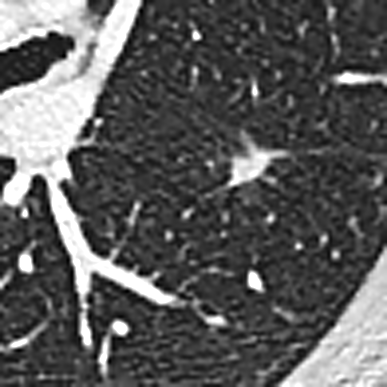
Thoracic CT, targeted axial slice, lung window settings.
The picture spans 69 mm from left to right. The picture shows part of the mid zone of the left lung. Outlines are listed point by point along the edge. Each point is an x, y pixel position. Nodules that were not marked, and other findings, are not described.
- Findings: Solid lung nodule in the left mid lung, surrounded by aerated lung, about 11 by 6 mm.
- Position: Its outline runs through (286, 156) (250, 143) (252, 156) (233, 160) (234, 187) (255, 180) (269, 162).
- Impression: 11 mm solid lung nodule in the mid zone of the left lung.